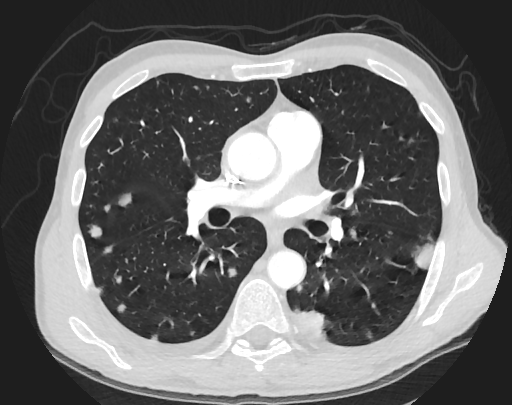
CT of the chest with intravenous contrast, an overview slice, then enlarged views.
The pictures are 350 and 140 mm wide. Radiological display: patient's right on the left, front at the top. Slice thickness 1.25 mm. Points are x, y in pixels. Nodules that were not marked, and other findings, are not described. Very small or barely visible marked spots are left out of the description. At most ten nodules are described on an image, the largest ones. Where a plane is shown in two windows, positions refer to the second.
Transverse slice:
This slice shows many lesions. (1) Nodule, 12 by 9 mm, in the right mid zone, at (96, 231). (2) 7 by 4 mm nodule in the mid zone of the right lung, at (108, 207). (3) Nodule, 9 by 6 mm, in the right mid zone, at (108, 250). (4) Nodule, 7 mm, in the right mid lung, posterior, at (121, 308). (5) Nodule, 12 by 8 mm, in the right mid lung, away from the chest wall, at (126, 199). (6) Nodule, 5 mm, in the right mid lung, posterior, at (154, 337). (7) Nodule, 7 mm, in the right mid zone, posteriorly, at (232, 272). (8) 32 by 20 mm solid mass in the mid zone of the left lung, posterior, at (312, 324). (9) Nodule, 9 by 6 mm, in the mid zone of the left lung, at (353, 233). (10) Solid nodule, 19 by 16 mm, in the mid zone of the left lung, in contact with the chest wall pleura, at (423, 256).
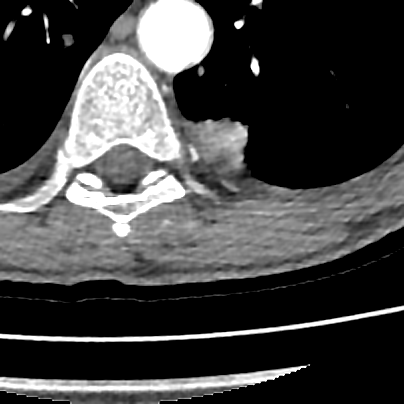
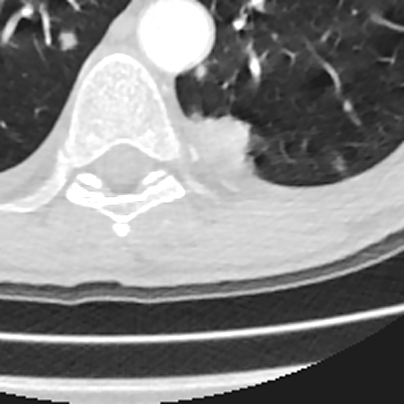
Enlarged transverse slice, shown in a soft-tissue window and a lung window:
There are four pulmonary lesions on this slice. (1) Nodule, 7 mm, at (68, 41). (2) Nodule, 6 by 4 mm, abutting the mediastinal or hilar structures, at (202, 71). (3) Solid mass, 32 by 20 mm, at (227, 143). (4) 6 mm nodule, at (340, 164).
Summary: These slices show multiple lesions in both lungs.